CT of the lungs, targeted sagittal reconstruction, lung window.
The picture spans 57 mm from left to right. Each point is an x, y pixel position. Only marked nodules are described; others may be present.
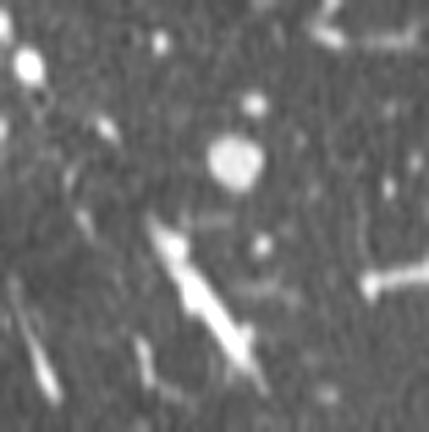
Findings: Solid nodule in the lung, about 0.8 x 0.7 cm. Position: (239, 162).
Conclusion: Solid nodule in the lung, 0.8 cm.